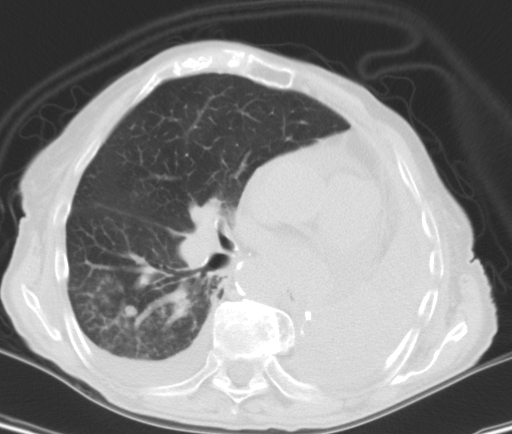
Chest CT, non-contrast, six axial slices from top to bottom, lung window settings.
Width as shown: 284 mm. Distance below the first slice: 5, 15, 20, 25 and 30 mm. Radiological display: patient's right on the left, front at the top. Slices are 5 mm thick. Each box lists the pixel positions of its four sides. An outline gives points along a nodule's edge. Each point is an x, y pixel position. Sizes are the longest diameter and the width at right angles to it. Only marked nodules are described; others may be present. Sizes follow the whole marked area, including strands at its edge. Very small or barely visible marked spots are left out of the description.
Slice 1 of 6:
There are two pulmonary nodules on this slice. (1) 7 mm nodule in the right lung, posteriorly, surrounded by aerated lung, within left=126, top=306, right=136, bottom=317. (2) 10 by 5 mm nodule, posteriorly, peripheral, outline (190, 302) (181, 300) (175, 304) (174, 309) (178, 310) (190, 306).
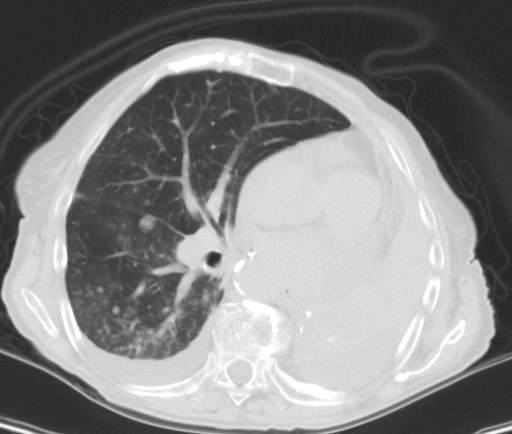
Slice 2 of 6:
At least eight lesions are seen on this slice. (1) Nodule, 4 mm, in the right lung, posterior, at (91, 294). (2) Nodule, 4 mm, in the right lung, posterior, surrounded by aerated lung, within left=98, top=288, right=104, bottom=294. (3) Nodule, 6 mm, in the right lung, posterior, away from the chest wall, within left=111, top=306, right=119, bottom=314. (4) Nodule, 8 by 5 mm, in the right lung, posteriorly, away from the chest wall, within left=124, top=307, right=135, bottom=316. (5) 3 mm nodule in the right lung, surrounded by aerated lung, at (135, 189). (6) Group of merging nodules or irregular mass, 30 by 13 mm, in the right lung, posteriorly, outline (163, 328) (153, 329) (141, 327) (136, 332) (135, 338) (130, 344) (114, 351) (128, 350) (133, 353) (139, 353) (147, 346) (155, 343). (7) 4 mm nodule in the right lung, surrounded by aerated lung, at (147, 202). (8) 12 by 8 mm nodule in the right lung, away from the chest wall, outline (152, 214) (148, 214) (140, 221) (140, 230) (142, 232) (151, 230) (154, 225) (155, 218).
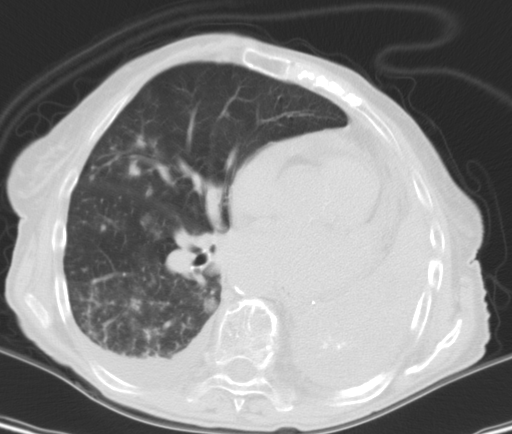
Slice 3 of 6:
At least five nodules are seen on this slice. (1) 5 by 3 mm nodule in the right lung, surrounded by aerated lung, within left=100, top=224, right=106, bottom=231. (2) 10 by 7 mm nodule in the right lung, surrounded by aerated lung, within left=129, top=159, right=140, bottom=176. (3) 6 mm nodule in the right lung, posterior, away from the chest wall, within left=129, top=299, right=138, bottom=309. (4) 9 by 6 mm cluster of touching nodules or irregular nodule in the right lung, anteriorly, away from the chest wall, within left=136, top=134, right=147, bottom=148. (5) 7 mm nodule in the right lung, anteriorly, away from the chest wall, within left=149, top=137, right=158, bottom=148.
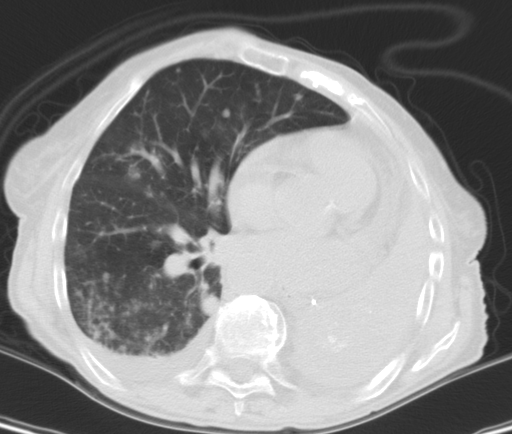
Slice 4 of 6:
This slice shows at least eight nodules. (1) Nodule, 7 mm, in the right lung, posterior, surrounded by aerated lung, within left=103, top=273, right=111, bottom=284. (2) Nodule, 9 mm, in the right lung, surrounded by aerated lung, within left=127, top=164, right=140, bottom=177. (3) 8 by 6 mm nodule in the right lung, surrounded by aerated lung, within left=143, top=187, right=154, bottom=197. (4) Nodule, 4 mm, in the right lung, posterior, subpleural, within left=146, top=336, right=152, bottom=341. (5) Nodule, 5 mm, in the right lung, posteriorly, at (165, 327). (6) Nodule, 3 mm, anterior, close to the pleura, at (178, 70). (7) 6 mm nodule, anteriorly, away from the chest wall, within left=221, top=107, right=230, bottom=118. (8) Nodule, 5 mm, anteriorly, close to the pleura, within left=294, top=94, right=302, bottom=101.
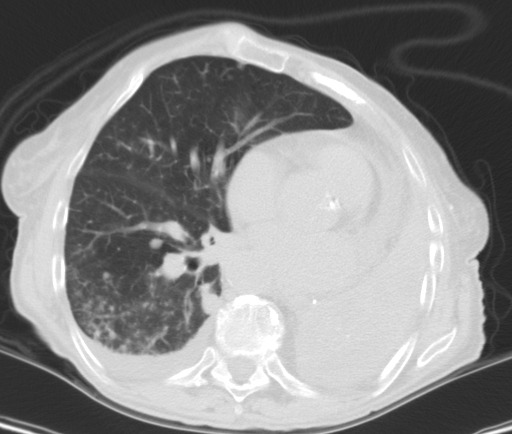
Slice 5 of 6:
This slice shows at least eight nodules. (1) 3 mm nodule in the right lung, posterior, peripheral, at (78, 294). (2) Nodule, 8 by 5 mm, in the right lung, posterior, peripheral, within left=82, top=299, right=92, bottom=311. (3) 8 by 5 mm nodule in the right lung, posterior, within left=96, top=300, right=106, bottom=312. (4) Nodule, 4 mm, in the right lung, posterior, within left=103, top=273, right=110, bottom=278. (5) Nodule, 4 mm, in the right lung, posterior, away from the chest wall, within left=109, top=305, right=115, bottom=311. (6) 8 by 6 mm nodule in the right lung, outline (155, 238) (149, 242) (149, 245) (154, 249) (157, 249) (161, 246) (163, 241). (7) Nodule, 4 mm, anterior, peripheral, within left=227, top=75, right=233, bottom=80. (8) Nodule, 4 mm, anterior, within left=237, top=62, right=244, bottom=68.
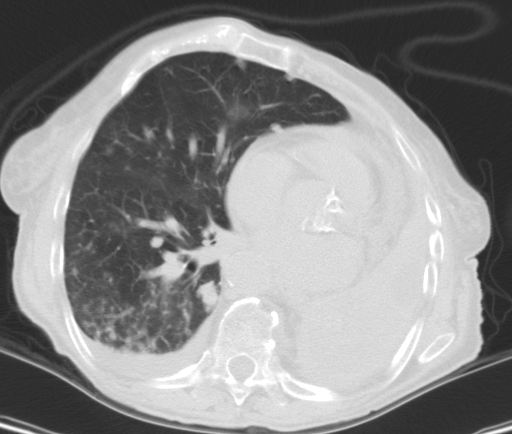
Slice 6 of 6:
This slice shows at least seven lesions. (1) Nodule, 5 mm, in the right lung, posteriorly, peripheral, within left=72, top=268, right=79, bottom=275. (2) Nodule, 5 mm, in the right lung, subpleural, within left=105, top=147, right=112, bottom=155. (3) Nodule, 6 mm, in the right lung, anteriorly, away from the chest wall, within left=143, top=128, right=153, bottom=138. (4) 78 by 42 mm irregular mass or group of merging nodules in the right lung, posterior, within left=83, top=282, right=218, bottom=376. (5) Nodule, 8 by 4 mm, anterior, abutting the pleura, within left=236, top=56, right=244, bottom=68. (6) 8 by 4 mm nodule, anteriorly, within left=271, top=122, right=284, bottom=129. (7) Nodule, 7 by 5 mm, anterior, in contact with the chest wall pleura, within left=284, top=71, right=294, bottom=81.
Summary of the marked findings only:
These slices show multiple lesions.